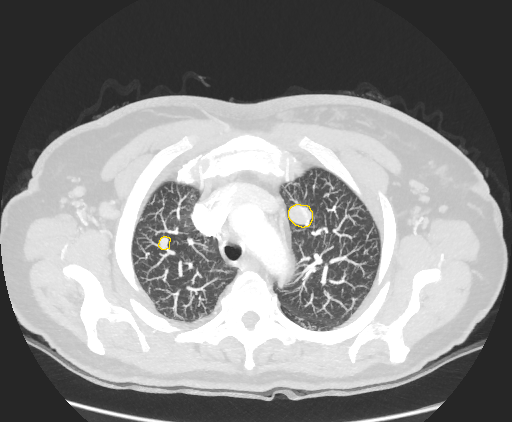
Chest CT, contrast-enhanced, 10 mm axial MIP, lung window (level -500, width 1500 HU).
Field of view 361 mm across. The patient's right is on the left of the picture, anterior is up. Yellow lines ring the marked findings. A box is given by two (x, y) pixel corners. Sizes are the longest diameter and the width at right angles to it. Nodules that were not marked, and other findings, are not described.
- Findings: Two nodules are seen on this projection. (1) Nodule, 8 mm, in the right upper lung, within (159, 237)-(169, 248). (2) 17 by 15 mm solid nodule in the left upper lobe, within (289, 205)-(311, 226).
- Impression: Multiple pulmonary nodules in both lungs, up to 17 mm here.